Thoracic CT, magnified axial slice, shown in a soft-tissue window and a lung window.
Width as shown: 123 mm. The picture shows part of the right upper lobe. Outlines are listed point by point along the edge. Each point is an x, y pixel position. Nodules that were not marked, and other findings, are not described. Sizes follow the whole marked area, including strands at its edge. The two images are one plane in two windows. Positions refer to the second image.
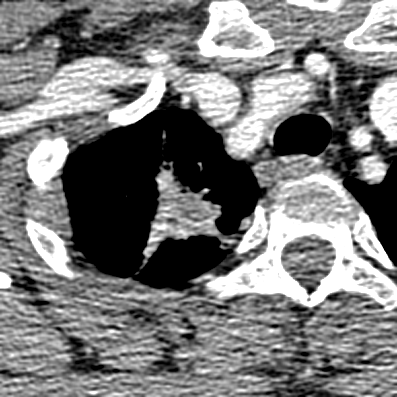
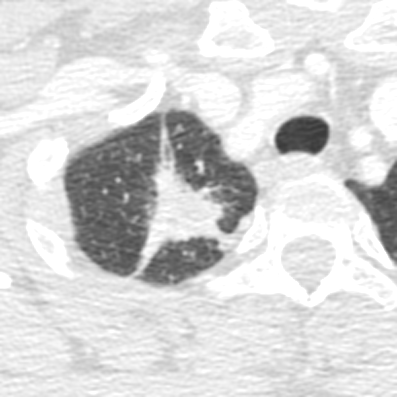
FINDINGS: An irregular solid mass is seen in the right upper lobe; it measures about 34 x 26 mm on this slice. It is of soft-tissue attenuation, about 80 HU. Its outline runs through 172,162 162,162 156,175 159,203 150,222 141,267 169,236 205,234 223,239 215,226 220,206 202,199 209,189 194,193 175,180.
Conclusion: Solid mass in the right upper lobe, 34 mm. A lung mass over 3 cm is treated as cancer until proven otherwise and usually needs PET/CT and tissue sampling.